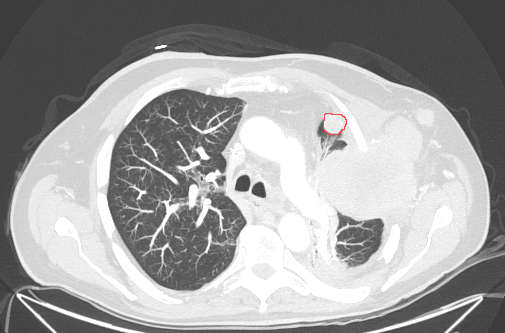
Thoracic CT, contrast-enhanced, axial maximum intensity projection, 11 mm slab, lung window settings.
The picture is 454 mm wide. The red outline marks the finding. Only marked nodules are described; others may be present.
This projection shows a solid nodule of about 2.1 x 2.0 cm in the left lung, anterior.